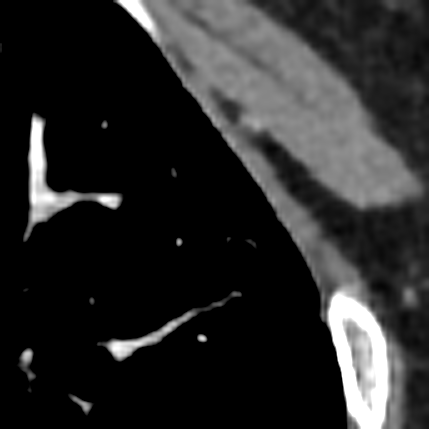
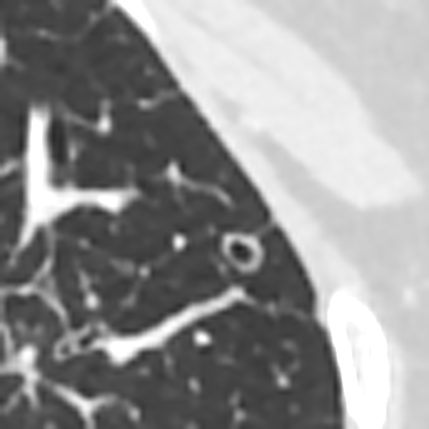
CT of the chest, one nodule in several planes.
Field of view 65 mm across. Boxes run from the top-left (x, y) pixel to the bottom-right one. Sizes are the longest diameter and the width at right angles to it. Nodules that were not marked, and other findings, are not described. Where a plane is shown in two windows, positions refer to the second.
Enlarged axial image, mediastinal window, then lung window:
Nodule in the lung, subpleural, about 7 mm. A small air space lies inside it, an air bronchogram or a cavity. It lies about 3 mm from the chest wall pleura. It lies within (224, 234) to (268, 278).
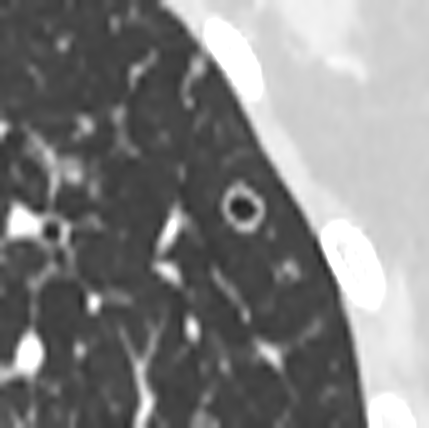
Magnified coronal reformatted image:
This plane shows two pulmonary nodules. (1) Nodule, 4 mm, within (188, 58) to (212, 81). (2) 8 x 6 mm nodule, within (226, 189) to (267, 229).
Summary: These slices show multiple nodules.